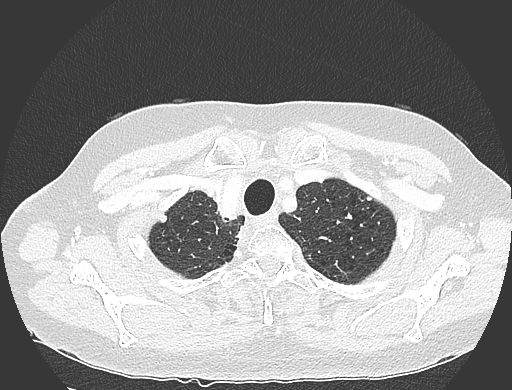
Thoracic CT, series of six axial images, cranial to caudal, lung window settings.
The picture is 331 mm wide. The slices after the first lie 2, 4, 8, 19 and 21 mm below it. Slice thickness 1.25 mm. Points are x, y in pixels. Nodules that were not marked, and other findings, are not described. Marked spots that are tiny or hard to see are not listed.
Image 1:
This slice shows three pulmonary nodules. (1) Lung nodule, 0.5 x 0.4 cm, in the right upper zone, at (164, 219). (2) 0.4 x 0.3 cm lung nodule in the upper zone of the left lung, surrounded by aerated lung, at (349, 216). (3) 0.4 x 0.2 cm lung nodule in the upper zone of the left lung, anterior, abutting the pleura, at (369, 198).
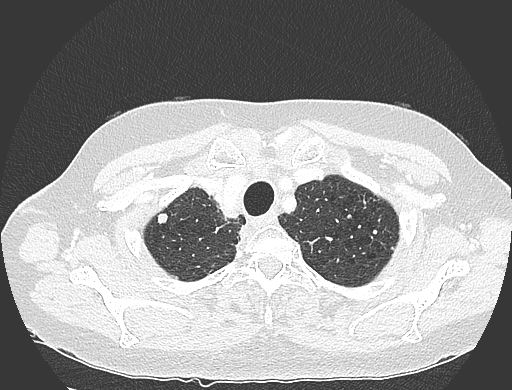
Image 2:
This slice shows at least three nodules. (1) Lung nodule, 0.8 x 0.6 cm, in the right upper zone, at (163, 218). (2) Lung nodule, 0.3 x 0.3 cm, in the upper zone of the left lung, at (349, 217). (3) Lung nodule, 0.4 x 0.3 cm, in the left upper lung, at (375, 232).
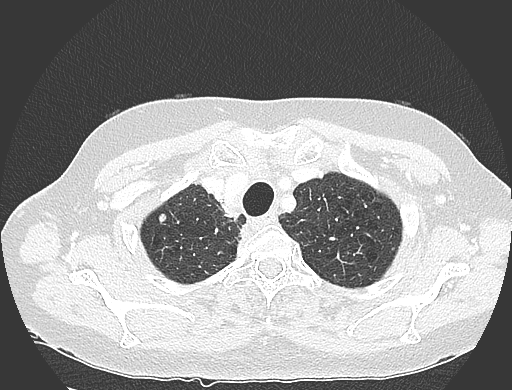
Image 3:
There is a lung nodule in the right upper lung, measuring about 0.6 x 0.5 cm. It lies at (163, 218).
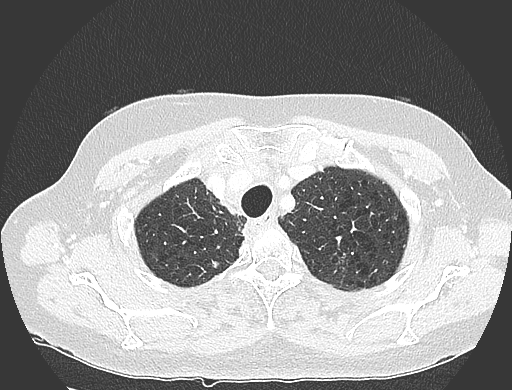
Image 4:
Lung nodule in the upper zone of the right lung, posterior, about 0.5 x 0.4 cm. It is larger on the slices below. Position: (216, 264).
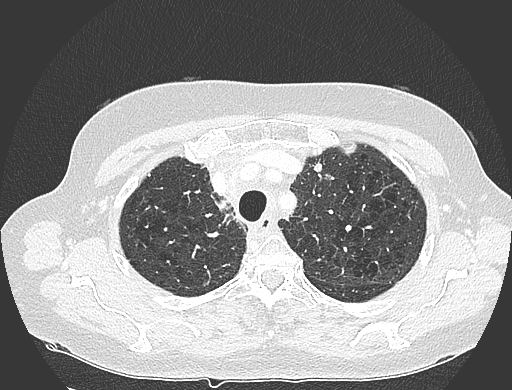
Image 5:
There are two pulmonary nodules on this slice. (1) 0.4 x 0.3 cm lung nodule in the right upper lung, at (166, 229). (2) Lung nodule, 0.7 x 0.5 cm, in the left upper zone, anteriorly, at (318, 168).
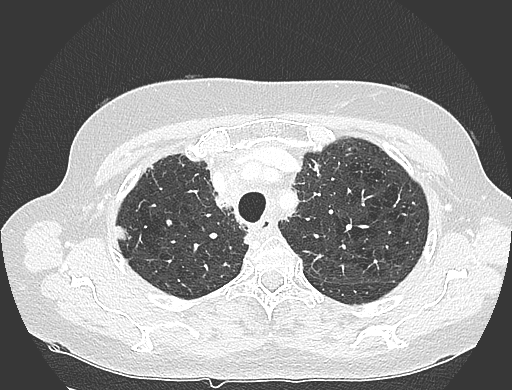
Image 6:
There are three pulmonary nodules on this slice. (1) Lung nodule, 1.1 x 0.7 cm, in the upper zone of the right lung, at (121, 233). (2) 0.4 x 0.4 cm lung nodule in the upper zone of the right lung, at (169, 222). (3) Lung nodule, 0.6 x 0.4 cm, in the right upper lung, at (247, 239).
Conclusion: These slices show multiple nodules in both lungs.